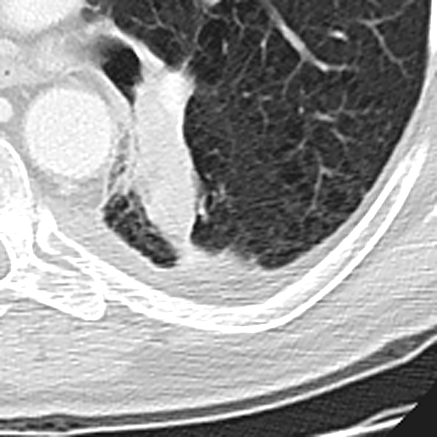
Thoracic CT, series of seven enlarged axial images, cranial to caudal, lung window settings.
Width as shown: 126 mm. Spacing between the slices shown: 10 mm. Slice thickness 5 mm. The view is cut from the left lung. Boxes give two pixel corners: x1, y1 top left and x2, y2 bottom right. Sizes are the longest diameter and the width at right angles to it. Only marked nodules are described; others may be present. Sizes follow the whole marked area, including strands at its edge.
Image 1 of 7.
Solid lung mass in the left lung, about 50 x 19 mm. It lies within x1=134 y1=76 x2=197 y2=246.
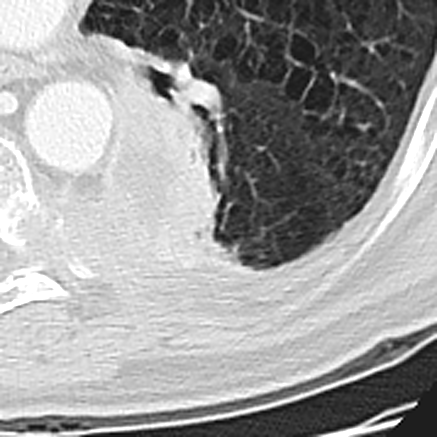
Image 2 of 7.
This slice shows a solid lung mass of about 69 x 34 mm in the left lung. It lies within x1=107 y1=76 x2=251 y2=272.
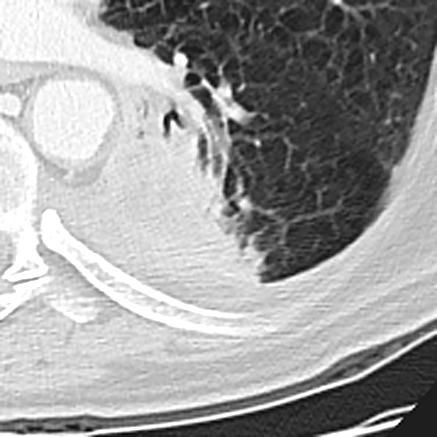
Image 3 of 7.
A solid lung mass is seen in the left lung; it measures about 72 x 40 mm on this slice. It is of uniform soft-tissue density and hides the vessels within it. Position: x1=83 y1=81 x2=264 y2=282.
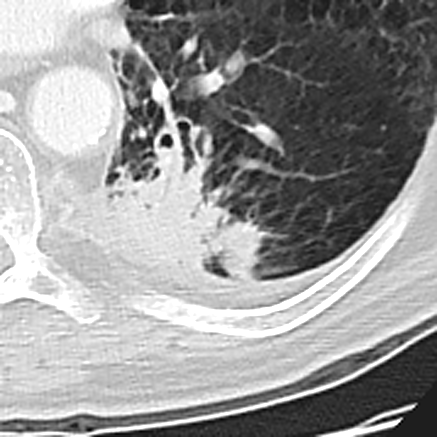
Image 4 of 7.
There is a solid lung mass in the left lung, measuring about 58 x 37 mm. Location on the image: x1=67 y1=151 x2=260 y2=287.
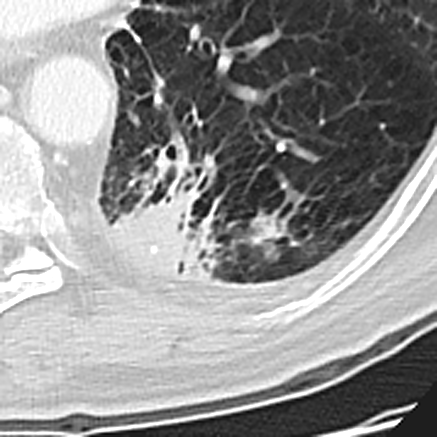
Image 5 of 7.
A solid lung mass is seen in the left lung; it measures about 33 x 27 mm on this slice. Its bounding box is x1=107 y1=188 x2=220 y2=280.
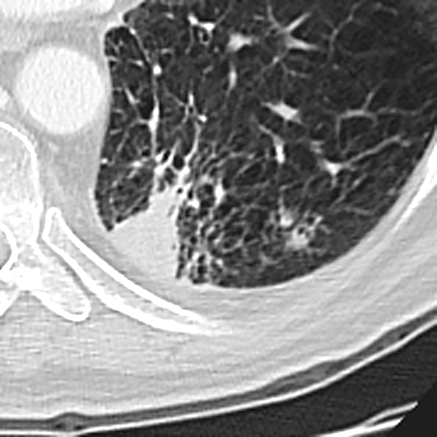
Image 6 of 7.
There are two pulmonary nodules on this slice. (1) Solid lung mass, 26 x 21 mm, in the left lung, within x1=110 y1=190 x2=182 y2=279. (2) Pulmonary nodule, 5 x 3 mm, in the left lung, within x1=292 y1=237 x2=307 y2=248.
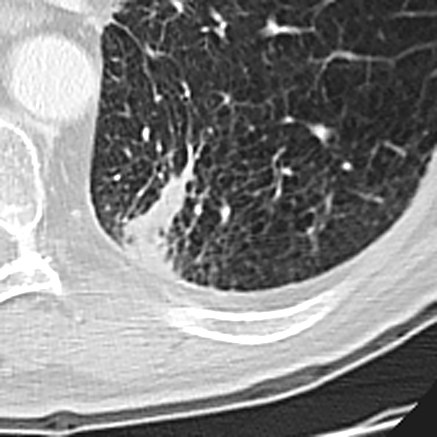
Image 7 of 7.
This slice shows a solid lung mass of about 27 x 16 mm in the left lung. Position: x1=127 y1=183 x2=185 y2=277.
Summary: These slices show two lesions in the left lung.